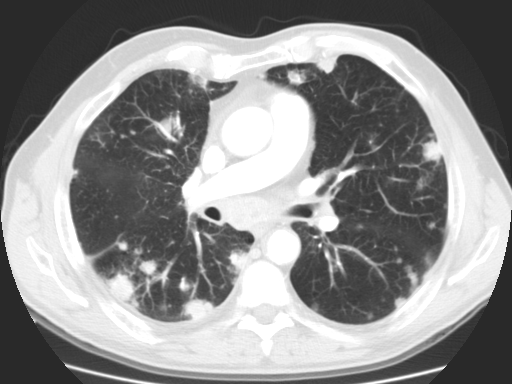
CT of the lungs with intravenous contrast, transverse slice, lung window settings.
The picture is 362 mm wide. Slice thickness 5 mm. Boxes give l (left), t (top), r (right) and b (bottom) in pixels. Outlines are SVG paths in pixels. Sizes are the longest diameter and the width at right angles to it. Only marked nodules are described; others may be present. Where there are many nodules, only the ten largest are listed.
Numerous pulmonary nodules are seen on this slice. (1) 29 by 13 mm solid nodule in the right lung, posterior, within l=110, t=274, r=139, b=307. (2) Nodule, 12 by 10 mm, in the mid zone of the right lung, posteriorly, outline M148 260L142 264L140 269L146 273H152L156 268V263L155 261Z. (3) 20 by 16 mm nodule in the right mid zone, anteriorly, outline M158 121V129L161 134L169 139H178L181 137L182 126L180 121L176 117L175 118L173 116L166 117Z. (4) 8 mm nodule in the mid zone of the right lung, posteriorly, within l=181, t=280, r=191, b=290. (5) Nodule, 22 by 13 mm, in the right mid lung, posteriorly, outline M182 312L186 315H198L211 308L212 303L210 301L203 299L192 300L191 298L183 304Z. (6) Nodule, 15 by 13 mm, in the right mid zone, posteriorly, outline M233 249L230 253V265L231 267L238 268L244 263L246 254L243 250Z. (7) Nodule, 14 by 11 mm, in the left mid lung, anterior, outline M290 70L289 79L298 84L304 83L305 80L304 72H301L299 70Z. (8) 15 by 9 mm nodule in the mid zone of the left lung, anterior, outline M336 58L328 59L319 63L317 66H320L324 71H331L335 66Z. (9) 10 by 7 mm nodule in the mid zone of the left lung, posteriorly, in contact with the chest wall pleura, within l=392, t=295, r=402, b=306. (10) 16 by 13 mm nodule in the left mid zone, abutting the pleura, outline M425 140L421 145V150L423 154L430 160L437 159L440 155V148L435 140Z.